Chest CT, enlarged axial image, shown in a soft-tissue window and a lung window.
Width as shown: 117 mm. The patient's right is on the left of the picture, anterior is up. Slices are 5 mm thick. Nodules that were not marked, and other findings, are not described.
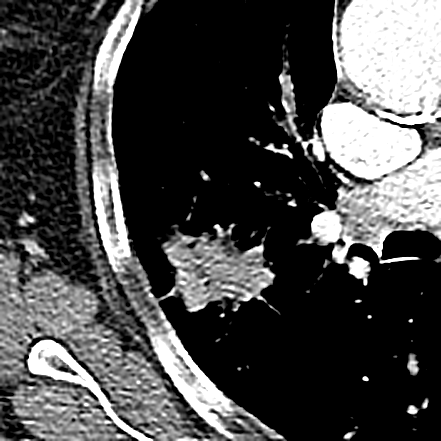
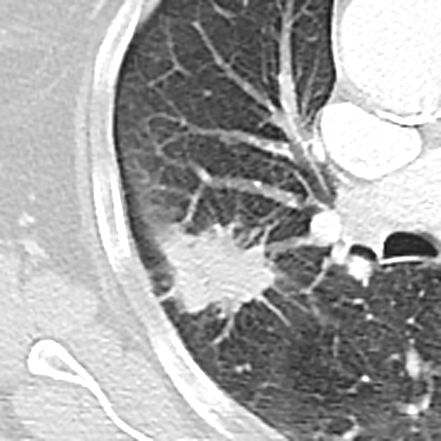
FINDINGS: This slice shows a solid mass of about 3.0 x 2.4 cm in the lung, close to the pleura. It is of soft-tissue attenuation, about 70 HU. It lies about 4 mm from the chest wall pleura.
Summary: 3.0 cm solid mass in the lung.